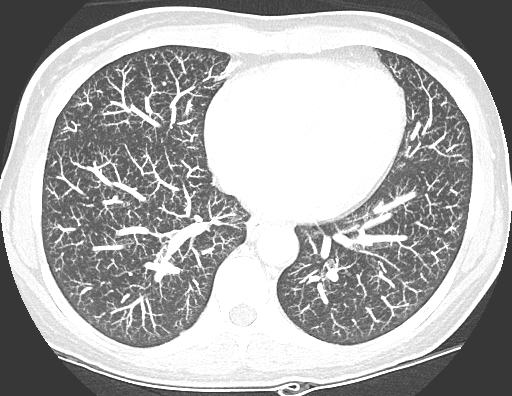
CT of the lungs, 9 mm axial MIP, lung window settings.
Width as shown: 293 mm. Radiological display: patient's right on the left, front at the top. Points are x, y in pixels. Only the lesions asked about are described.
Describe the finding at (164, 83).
Nodule in the right lung, anterior, about 0.4 x 0.3 cm.